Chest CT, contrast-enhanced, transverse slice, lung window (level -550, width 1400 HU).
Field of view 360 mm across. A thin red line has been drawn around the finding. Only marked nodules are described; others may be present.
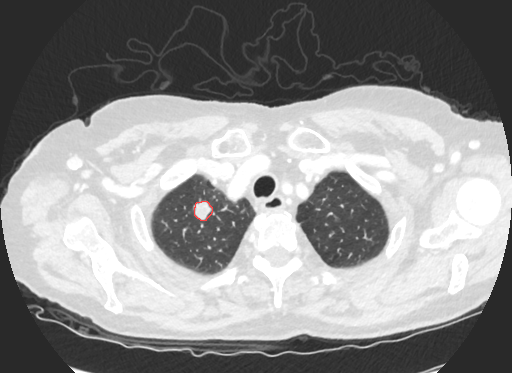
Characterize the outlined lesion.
This slice shows a solid nodule of about 1.3 x 1.2 cm in the right apical zone, surrounded by aerated lung.
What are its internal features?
It is of uniform soft-tissue density and hides the vessels within it.